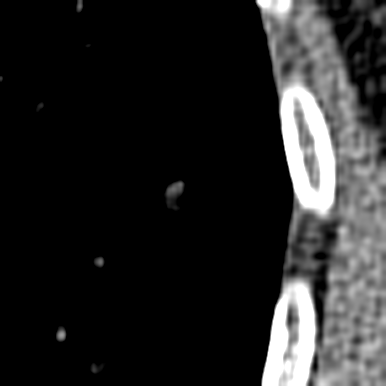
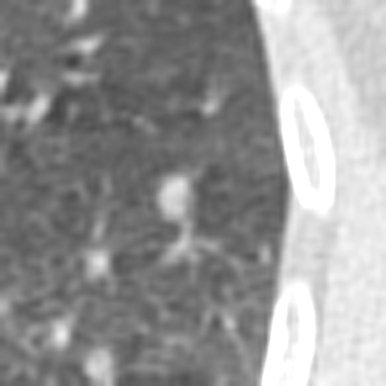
Thoracic CT, several views of one nodule.
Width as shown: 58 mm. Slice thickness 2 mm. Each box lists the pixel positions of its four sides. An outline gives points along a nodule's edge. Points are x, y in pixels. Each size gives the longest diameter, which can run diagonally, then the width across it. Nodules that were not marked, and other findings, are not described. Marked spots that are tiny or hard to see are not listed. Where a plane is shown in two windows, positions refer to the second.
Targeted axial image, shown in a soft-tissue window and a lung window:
There is a nodule in the lung, measuring about 0.7 x 0.5 cm. Outline: (187, 175) (175, 176) (159, 198) (167, 221) (181, 221) (189, 213) (195, 190).
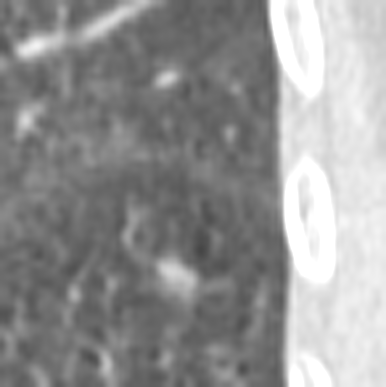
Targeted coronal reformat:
A nodule is seen in the lung; it measures about 0.6 x 0.5 cm on this plane. Location on the image: left=163, top=260, right=196, bottom=293.
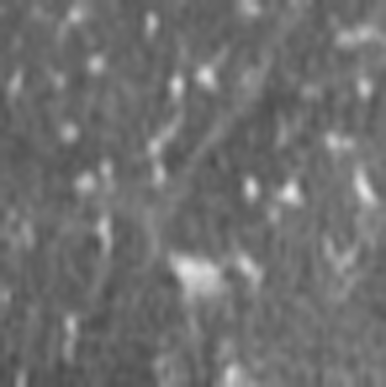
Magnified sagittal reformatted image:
A nodule is seen in the lung; it measures about 0.7 x 0.6 cm on this plane. Its edge follows (175, 263) (188, 292) (209, 292) (218, 284) (219, 270) (208, 261).
Conclusion: Nodule in the lung. It measures 0.7 x 0.5 cm on its widest slice and 5 mm from top to bottom, volume about 110 mm³.